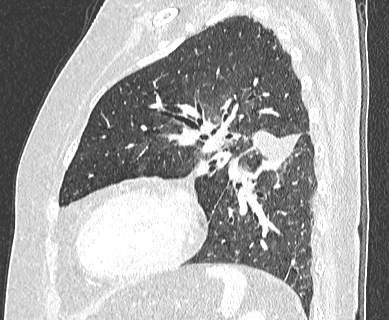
CT of the chest, contrast-enhanced, sagittal reformatted image, lung window.
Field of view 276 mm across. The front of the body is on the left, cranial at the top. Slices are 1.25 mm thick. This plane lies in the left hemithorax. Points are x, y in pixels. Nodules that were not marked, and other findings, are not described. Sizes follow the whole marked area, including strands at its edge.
There is an irregular solid lung mass in the left mid lung, posterior, measuring about 36 by 28 mm. It is dense throughout, with no ground-glass part. It lies at (277, 149).